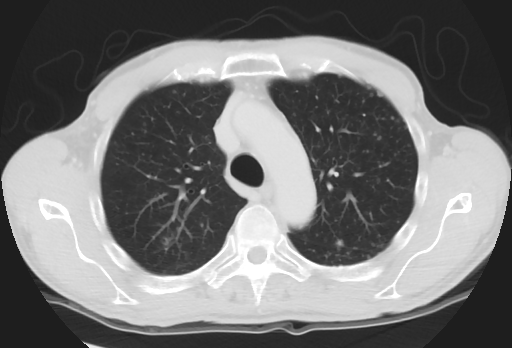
Thoracic CT, axial slice, lung window (level -450, width 1500 HU).
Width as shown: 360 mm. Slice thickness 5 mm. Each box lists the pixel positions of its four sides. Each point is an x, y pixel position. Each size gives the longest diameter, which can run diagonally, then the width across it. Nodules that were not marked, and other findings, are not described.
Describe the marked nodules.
At least six nodules are seen on this slice. (1) 7 mm lung nodule in the left upper zone, posteriorly, subpleural, within left=337, top=240, right=345, bottom=250. (2) Lung nodule, 4 mm, in the upper zone of the left lung, anterior, abutting the pleura, at (369, 87). (3) 4 mm lung nodule in the left upper zone, anteriorly, at (371, 94). (4) 4 mm cluster of touching nodules or irregular nodule in the upper zone of the left lung, surrounded by aerated lung, within left=373, top=132, right=382, bottom=141. (5) 6 x 3 mm lung nodule in the upper zone of the left lung, anteriorly, in contact with the chest wall pleura, within left=377, top=91, right=383, bottom=96. (6) Lung nodule, 4 mm, in the upper zone of the left lung, anteriorly, peripheral, at (393, 118).